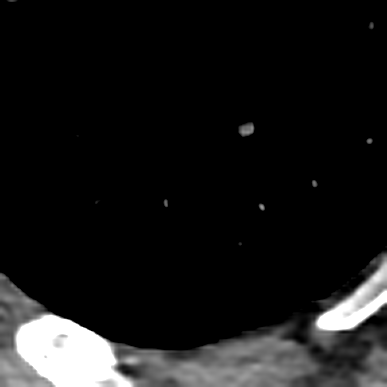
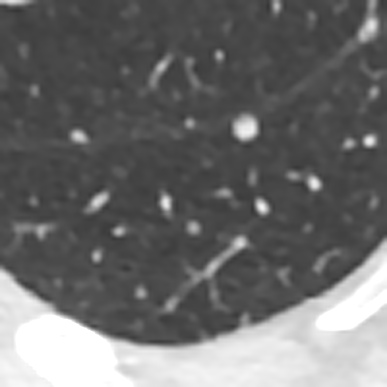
CT of the lungs, magnified transverse slice, shown in a soft-tissue window and a lung window.
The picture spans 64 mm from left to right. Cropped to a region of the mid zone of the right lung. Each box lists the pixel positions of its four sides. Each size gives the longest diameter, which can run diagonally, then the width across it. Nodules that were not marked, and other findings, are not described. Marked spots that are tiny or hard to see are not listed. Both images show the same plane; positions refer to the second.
FINDINGS: This slice shows a lung nodule of about 5 mm in the mid zone of the right lung, away from the chest wall. It lies within left=232, top=112, right=262, bottom=142.
Summary: Lung nodule in the right mid zone, mean diameter 5 mm.